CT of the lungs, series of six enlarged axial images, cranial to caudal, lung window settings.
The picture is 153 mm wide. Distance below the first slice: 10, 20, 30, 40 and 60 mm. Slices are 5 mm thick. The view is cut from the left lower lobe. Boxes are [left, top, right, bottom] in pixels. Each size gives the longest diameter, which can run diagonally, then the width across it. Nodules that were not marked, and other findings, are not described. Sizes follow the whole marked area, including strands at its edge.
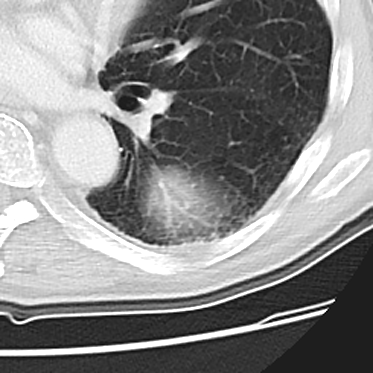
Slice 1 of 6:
There is a solid mass in the left lower lobe, measuring about 41 by 33 mm. It lies within [135, 164, 233, 240].
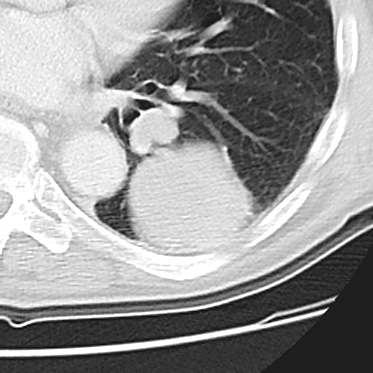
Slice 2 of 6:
There is a solid mass in the left lower lobe, measuring about 61 by 52 mm. Location on the image: [128, 117, 255, 253].
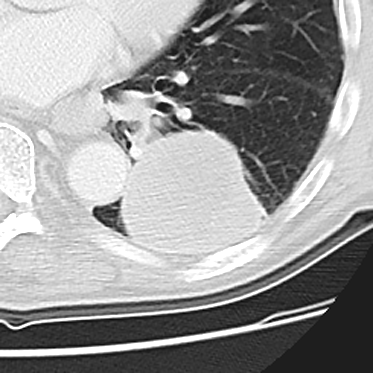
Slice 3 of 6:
A solid mass is seen in the left lower lobe; it measures about 62 by 57 mm on this slice. It is of uniform soft-tissue density and hides the vessels within it. It lies within [123, 119, 265, 256].
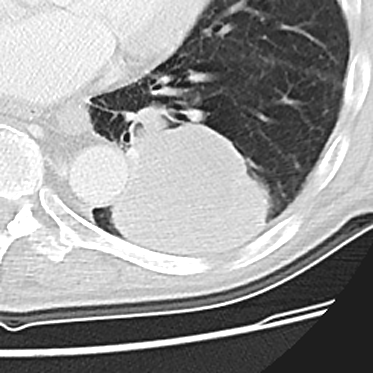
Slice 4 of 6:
This slice shows a solid mass of about 66 by 59 mm in the left lower lobe. Its bounding box is [114, 117, 272, 253].
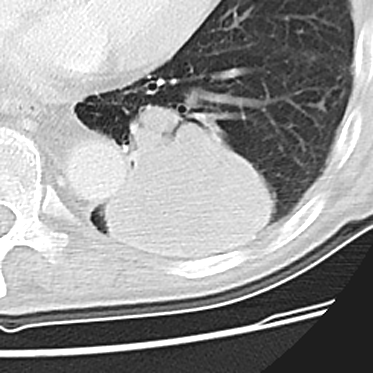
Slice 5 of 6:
There is a solid mass in the left lower lobe, measuring about 72 by 65 mm. Position: [105, 107, 276, 258].
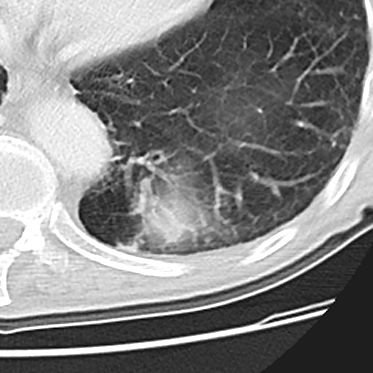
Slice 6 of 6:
There is a group of merging nodules or irregular mass in the left lower lobe, measuring about 42 by 34 mm. Position: [115, 171, 212, 252].
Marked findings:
Solid mass in the left lower lobe, up to 72 mm on these images.